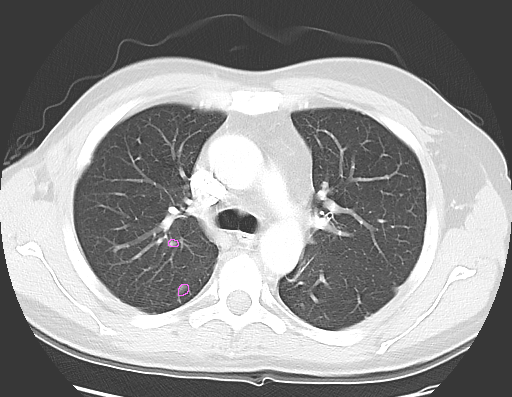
CT of the lungs, axial slice, lung window (level -600, width 1500 HU).
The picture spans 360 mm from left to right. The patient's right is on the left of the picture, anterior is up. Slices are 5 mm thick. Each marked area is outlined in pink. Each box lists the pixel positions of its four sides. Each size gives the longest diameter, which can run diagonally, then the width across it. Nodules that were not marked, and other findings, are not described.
- Findings: There are two pulmonary nodules on this slice. (1) Nodule, 0.6 x 0.4 cm, in the right lung, surrounded by aerated lung, within left=169, top=240, right=177, bottom=245. (2) Nodule, 0.8 x 0.6 cm, in the right lung, posterior, within left=179, top=285, right=187, bottom=294.